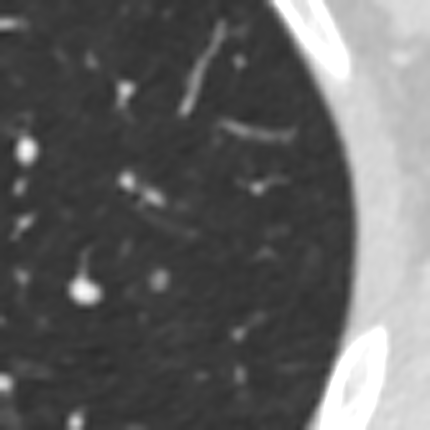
Thoracic CT, enlarged axial image, lung window.
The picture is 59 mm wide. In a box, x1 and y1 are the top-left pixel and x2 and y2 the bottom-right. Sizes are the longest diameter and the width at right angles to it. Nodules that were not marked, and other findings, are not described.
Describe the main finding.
There is a nodule in the lung, measuring about 3 mm.
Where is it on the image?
Position: x1=149 y1=271 x2=168 y2=294.